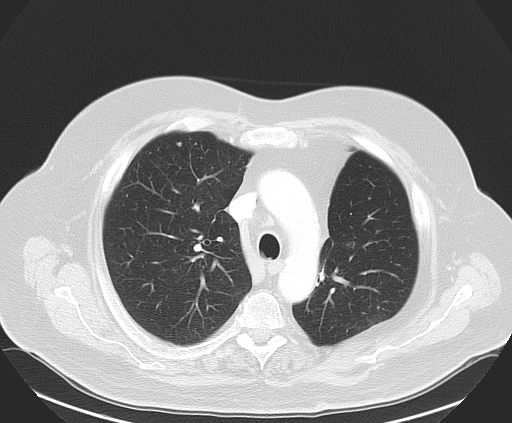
CT of the chest, contrast-enhanced, series of four axial images, cranial to caudal, lung window (level -550, width 1400 HU).
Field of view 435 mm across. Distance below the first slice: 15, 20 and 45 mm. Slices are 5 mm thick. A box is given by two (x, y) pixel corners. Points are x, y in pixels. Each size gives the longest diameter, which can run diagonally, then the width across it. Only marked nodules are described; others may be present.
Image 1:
This slice shows a lung nodule of about 5 mm in the right upper zone, anterior, subpleural. It lies at (179, 144).
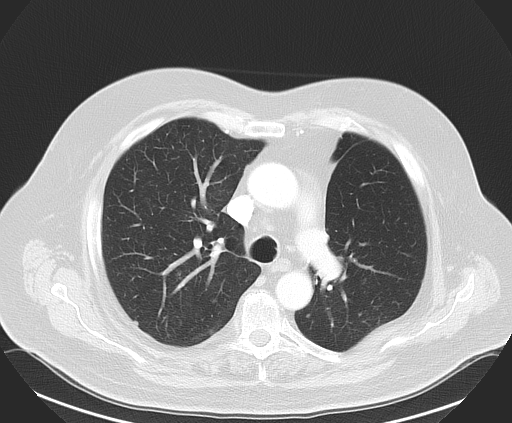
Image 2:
There are two pulmonary nodules on this slice. (1) Lung nodule, 6 by 3 mm, in the right upper zone, posteriorly, abutting the pleura, at (136, 322). (2) 4 mm lung nodule in the left upper zone, posteriorly, at (309, 315).
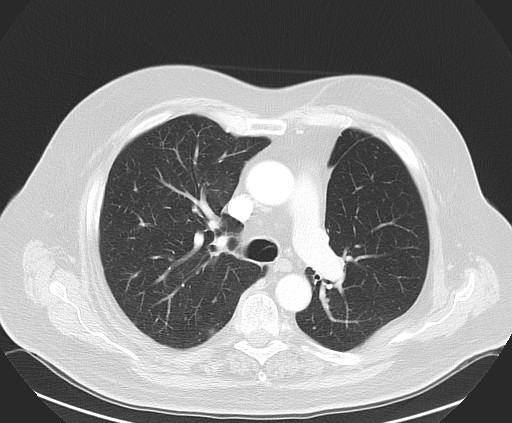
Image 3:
Two nodules are seen on this slice. (1) 6 by 4 mm lung nodule in the right lung, posterior, within (208, 328)-(214, 333). (2) 4 mm lung nodule in the left lung, posterior, at (315, 328).
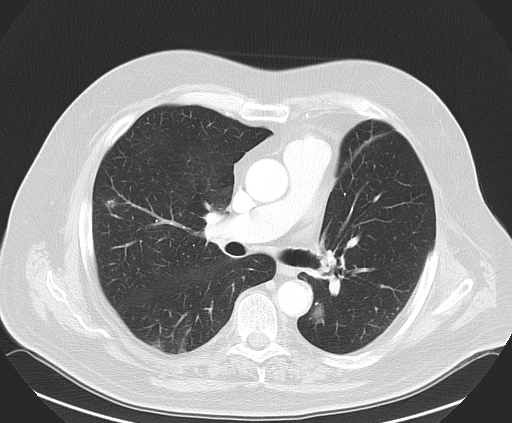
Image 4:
There are two pulmonary nodules on this slice. (1) 11 by 8 mm lung nodule in the right lung, within (106, 200)-(117, 208). (2) 18 by 13 mm solid lung nodule in the left mid lung, posterior, within (310, 302)-(324, 322).
Summary: Multiple pulmonary nodules in both lungs.